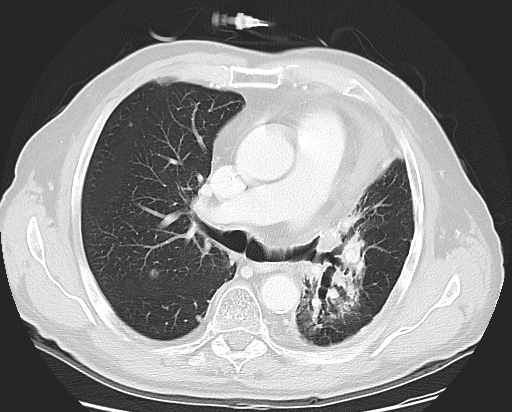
CT of the lungs, axial slice, lung window settings.
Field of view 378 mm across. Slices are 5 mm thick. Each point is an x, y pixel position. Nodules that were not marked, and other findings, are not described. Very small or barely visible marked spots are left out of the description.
FINDINGS: This slice shows at least two nodules. (1) 4 mm nodule in the right lung, anteriorly, away from the chest wall, at (131, 123). (2) 5 mm nodule in the right lung, posteriorly, at (194, 303).
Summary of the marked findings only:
Multiple pulmonary nodules in the right lung, up to 5 mm here.